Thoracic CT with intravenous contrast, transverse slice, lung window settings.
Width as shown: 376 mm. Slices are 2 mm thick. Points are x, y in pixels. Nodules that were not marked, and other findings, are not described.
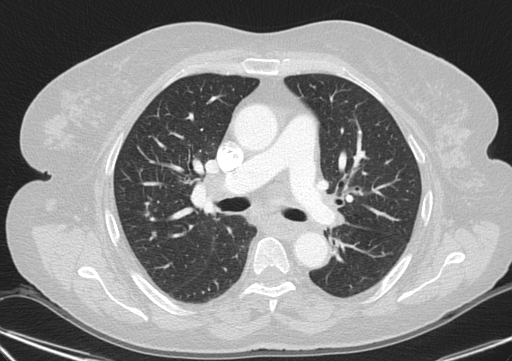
Description: A nodule is seen in the mid zone of the right lung; it measures about 4 mm on this slice. Position: (147, 214).